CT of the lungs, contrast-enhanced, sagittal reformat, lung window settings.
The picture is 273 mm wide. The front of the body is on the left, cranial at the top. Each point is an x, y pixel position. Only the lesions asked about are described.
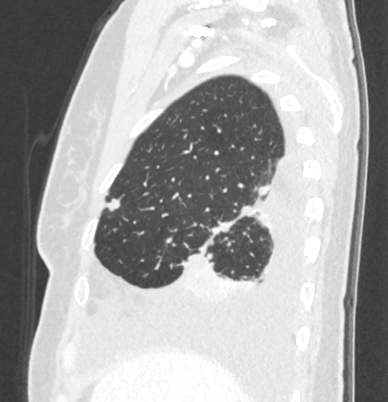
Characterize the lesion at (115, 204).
Solid nodule in the lung, anteriorly, about 11 x 8 mm.
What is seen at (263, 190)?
Solid nodule in the lung, posteriorly, about 8 mm. It is dense throughout, with no ground-glass part.